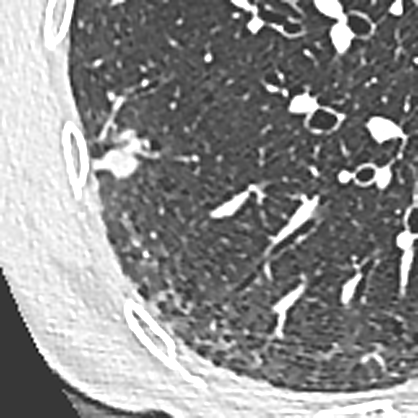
Chest CT, series of seven magnified axial images, cranial to caudal, lung window.
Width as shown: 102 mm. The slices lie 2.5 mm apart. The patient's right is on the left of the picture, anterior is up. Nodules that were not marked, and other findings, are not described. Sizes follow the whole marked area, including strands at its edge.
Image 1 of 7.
Solid nodule in the lung, about 13 by 10 mm. It is larger on the slices below.
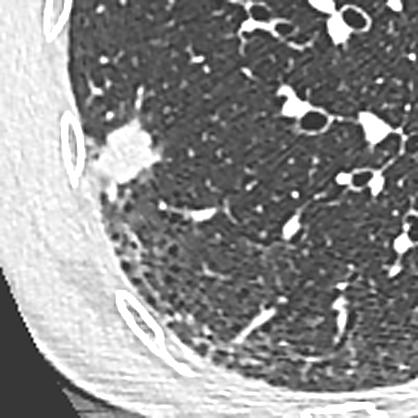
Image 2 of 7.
This slice shows a solid nodule of about 21 by 16 mm in the lung, against the costal pleura.
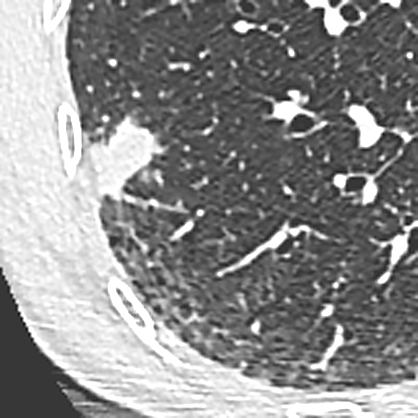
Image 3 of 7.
There is an irregular solid nodule in the lung, in contact with the chest wall pleura, measuring about 21 by 18 mm. It is dense throughout, with no ground-glass part.
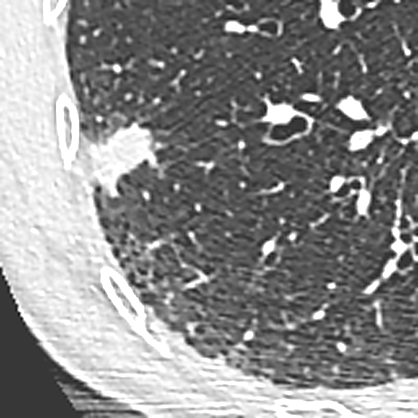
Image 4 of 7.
This slice shows an irregular solid nodule of about 20 by 17 mm in the lung, in contact with the chest wall pleura.
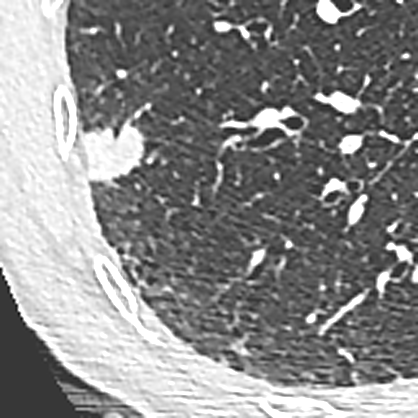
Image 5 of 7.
This slice shows a solid nodule of about 17 by 16 mm in the lung, in contact with the chest wall pleura.
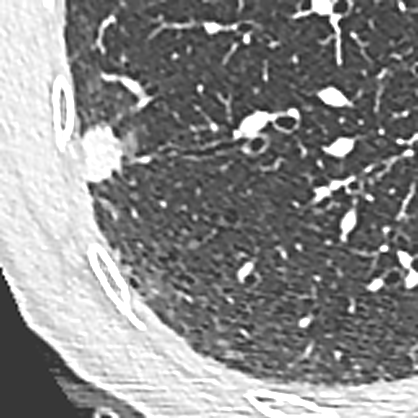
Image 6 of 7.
There is a solid nodule in the lung, measuring about 15 by 13 mm.
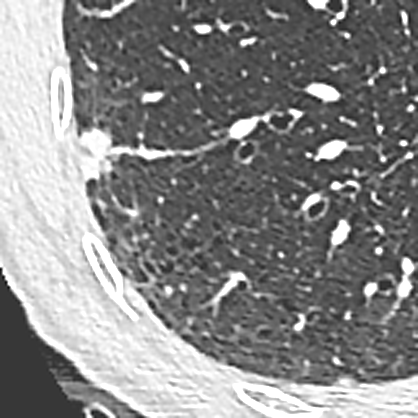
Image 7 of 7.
A solid nodule is seen in the lung; it measures about 14 by 10 mm on this slice.
Summary: Solid nodule in the lung. It is 21 by 18 mm at its widest and spans 20 mm craniocaudally.